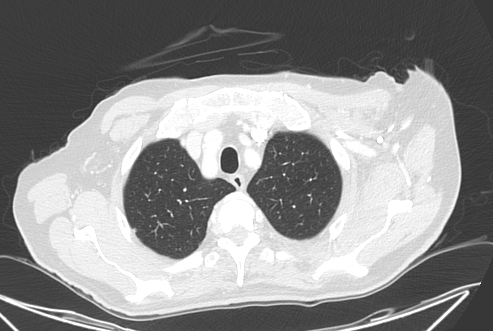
CT of the chest with intravenous contrast, axial image, lung window.
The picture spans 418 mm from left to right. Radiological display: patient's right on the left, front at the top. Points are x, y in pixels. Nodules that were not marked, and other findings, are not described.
FINDINGS: This slice shows a pulmonary nodule of about 0.5 x 0.4 cm in the upper zone of the right lung, posterior, in contact with the chest wall pleura. Location on the image: (135, 230).